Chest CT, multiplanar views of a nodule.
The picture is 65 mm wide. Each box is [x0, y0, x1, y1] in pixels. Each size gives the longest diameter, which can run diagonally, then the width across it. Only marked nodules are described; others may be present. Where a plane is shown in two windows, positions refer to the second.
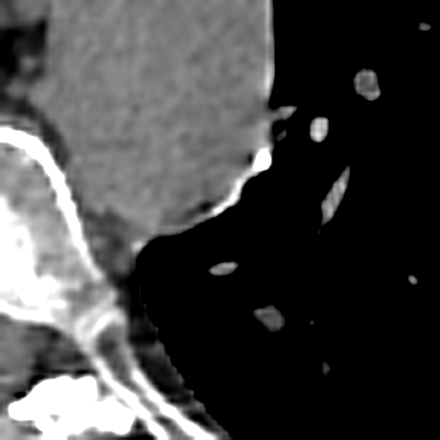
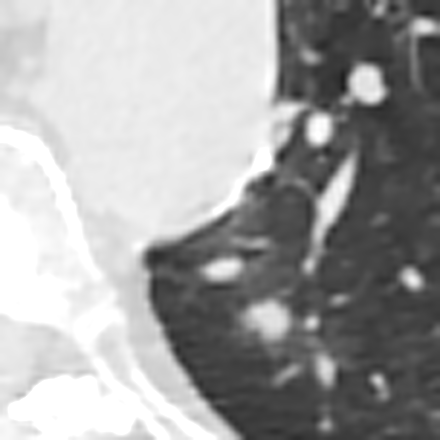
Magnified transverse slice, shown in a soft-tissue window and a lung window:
There is a solid nodule in the lung, away from the chest wall, measuring about 0.7 x 0.6 cm. It lies within [249, 301, 294, 344].
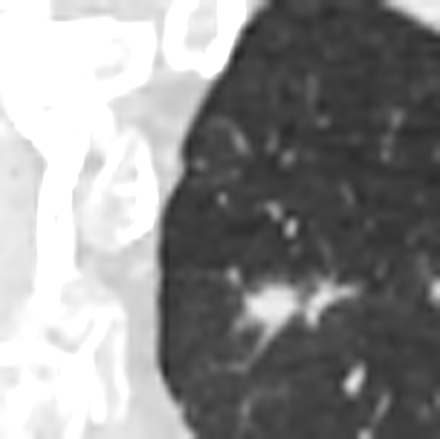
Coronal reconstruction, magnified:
Solid nodule in the lung, about 0.7 x 0.6 cm. Position: [253, 287, 294, 328].
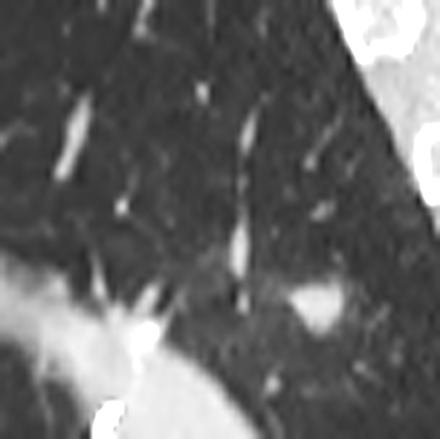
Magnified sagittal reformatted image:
Solid nodule in the lung, about 0.7 x 0.7 cm. Its bounding box is [299, 287, 343, 328].
Impression: Solid nodule in the lung. It is 0.7 x 0.6 cm at its widest and spans 6 mm craniocaudally.